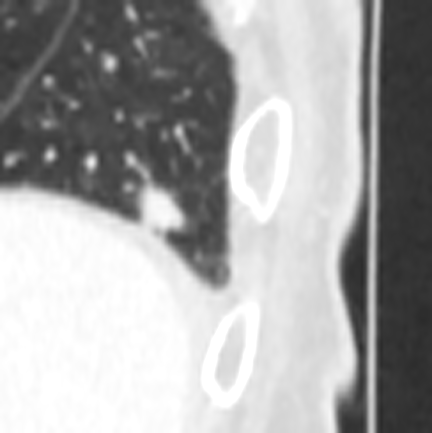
CT of the chest, targeted sagittal reformat, lung window (level -550, width 1400 HU).
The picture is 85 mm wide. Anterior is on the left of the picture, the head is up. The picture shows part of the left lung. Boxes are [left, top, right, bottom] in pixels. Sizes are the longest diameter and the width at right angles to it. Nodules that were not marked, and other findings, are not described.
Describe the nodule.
Solid lung nodule in the left lung, about 1.1 x 0.8 cm.
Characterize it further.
It is dense throughout, with no ground-glass part.
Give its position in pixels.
It lies within [139, 191, 185, 228].